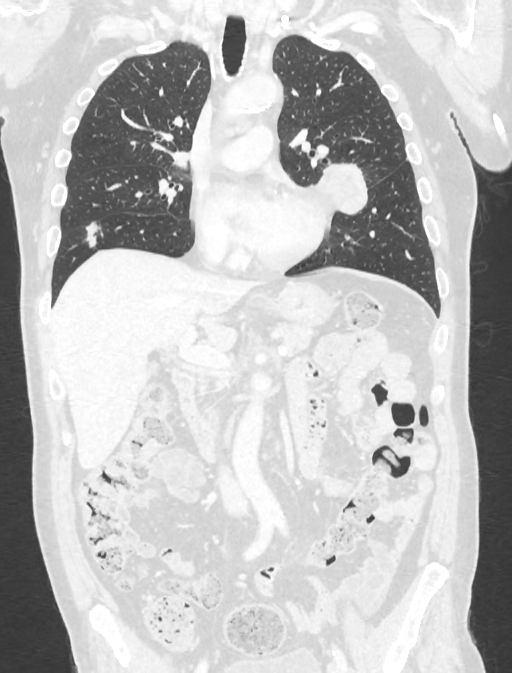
CT of the lungs, coronal reconstruction, lung window.
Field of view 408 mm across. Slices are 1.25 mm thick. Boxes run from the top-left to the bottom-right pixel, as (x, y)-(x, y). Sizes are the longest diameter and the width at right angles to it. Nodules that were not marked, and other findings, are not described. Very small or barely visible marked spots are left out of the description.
Findings: Solid lung mass in the left lung, about 4.6 x 4.2 cm. It lies within (312, 163)-(368, 215).